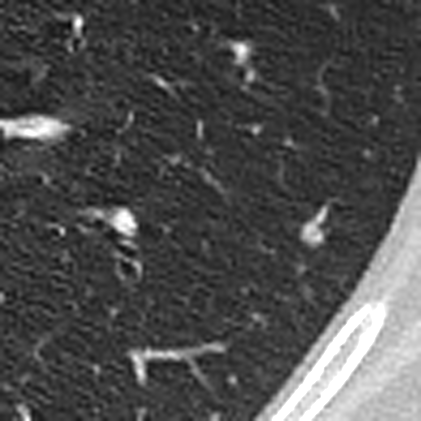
Chest CT, magnified transverse slice, lung window settings.
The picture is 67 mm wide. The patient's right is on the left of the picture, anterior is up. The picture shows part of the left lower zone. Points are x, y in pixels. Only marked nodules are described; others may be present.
Findings: A solid lung nodule is seen in the lower zone of the left lung; it measures about 5 mm on this slice. Location on the image: (315, 236).